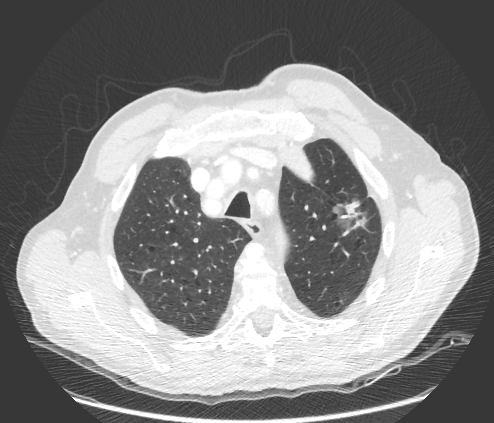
CT of the lungs with intravenous contrast, transverse slice at the level of the upper lung zones, lung window settings.
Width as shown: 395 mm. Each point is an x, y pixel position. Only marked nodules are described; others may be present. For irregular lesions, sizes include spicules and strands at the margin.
Description: Two lesions are seen on this slice. (1) 31 x 21 mm solid mass in the left upper lung, at (295, 159). (2) 22 x 20 mm solid nodule in the left upper zone, peripheral, at (351, 209).
IMPRESSION: Multiple pulmonary lesions in the left lung, up to 31 mm here.